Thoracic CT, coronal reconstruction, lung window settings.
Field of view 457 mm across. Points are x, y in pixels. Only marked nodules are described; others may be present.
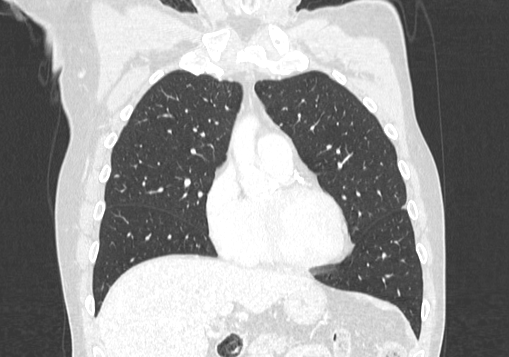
- Findings: Nodule in the right mid lung, about 5 mm.
- Position: It lies at (117, 175).